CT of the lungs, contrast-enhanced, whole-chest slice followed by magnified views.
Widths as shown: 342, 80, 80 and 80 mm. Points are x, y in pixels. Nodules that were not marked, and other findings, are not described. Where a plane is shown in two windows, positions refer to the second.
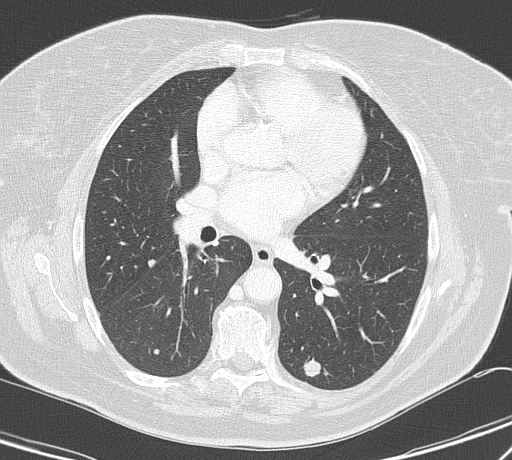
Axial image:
Three nodules are seen on this slice. (1) 7 x 5 mm nodule in the right mid lung, surrounded by aerated lung, at (152, 262). (2) Nodule, 5 mm, in the right mid lung, posteriorly, at (156, 352). (3) 13 x 12 mm solid nodule in the left lung, posteriorly, subpleural, at (312, 369).
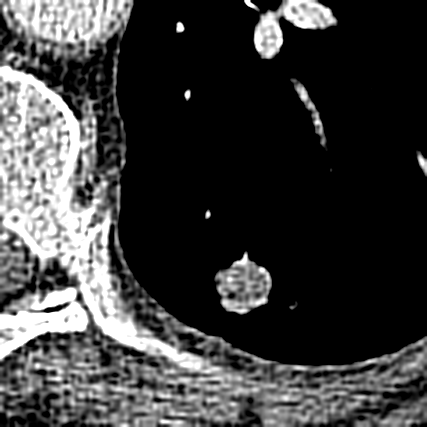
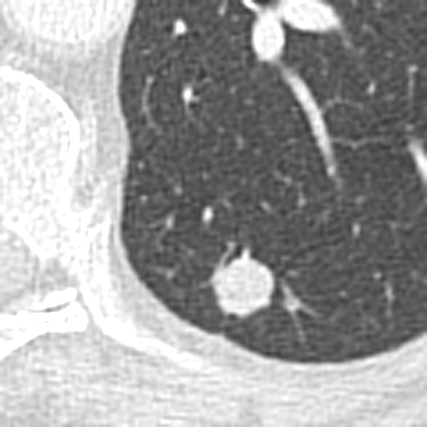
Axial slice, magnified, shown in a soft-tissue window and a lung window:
A solid nodule is seen in the left lung, close to the pleura; it measures about 13 x 12 mm on this slice. It is of uniform soft-tissue density and hides the vessels within it. On the soft-tissue window it remains visible, about 20 HU.
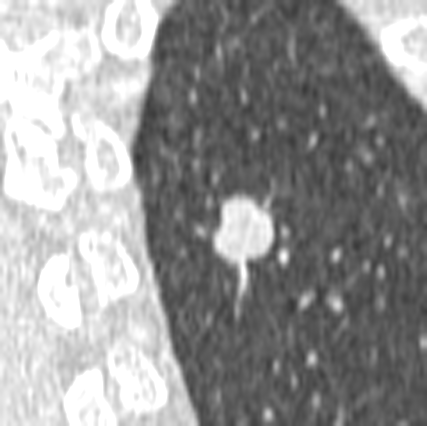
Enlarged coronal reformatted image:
There is a solid nodule in the left lung, measuring about 14 x 12 mm.
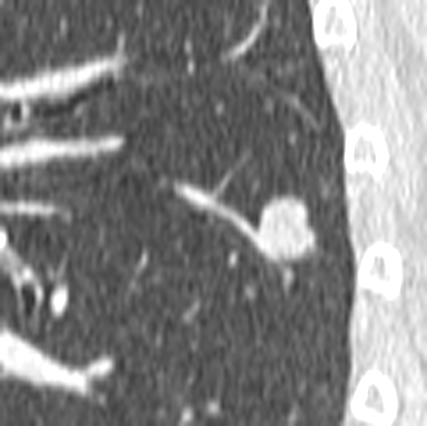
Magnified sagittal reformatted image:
A solid nodule is seen in the left lung; it measures about 14 x 13 mm on this plane.
IMPRESSION: These slices show multiple nodules in both lungs.